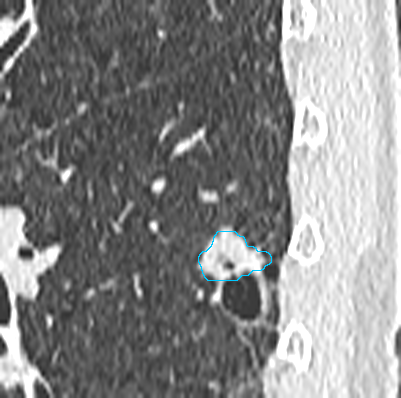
CT of the chest, targeted sagittal reconstruction, lung window.
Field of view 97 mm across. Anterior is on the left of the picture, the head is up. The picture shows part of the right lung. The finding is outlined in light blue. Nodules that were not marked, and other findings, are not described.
FINDINGS: This plane shows a solid nodule of about 17 by 11 mm in the right lung.